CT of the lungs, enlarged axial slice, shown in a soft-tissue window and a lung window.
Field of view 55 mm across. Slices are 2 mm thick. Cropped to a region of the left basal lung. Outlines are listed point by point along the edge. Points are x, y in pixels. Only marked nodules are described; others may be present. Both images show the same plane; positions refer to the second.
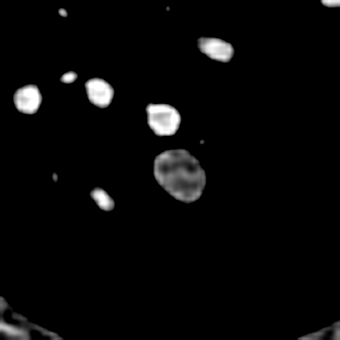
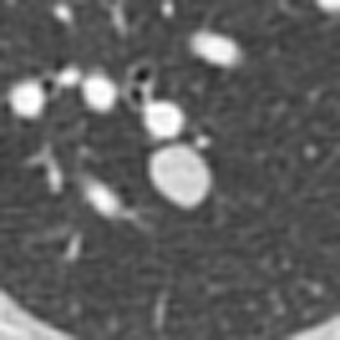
Findings: There is a solid nodule in the left basal lung, surrounded by aerated lung, measuring about 11 by 9 mm. It is of uniform soft-tissue density and hides the vessels within it. Its outline runs through (166, 147) (153, 159) (153, 185) (179, 211) (194, 212) (212, 189) (212, 175) (197, 154).
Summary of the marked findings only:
Solid nodule in the left basal zone, 11 mm.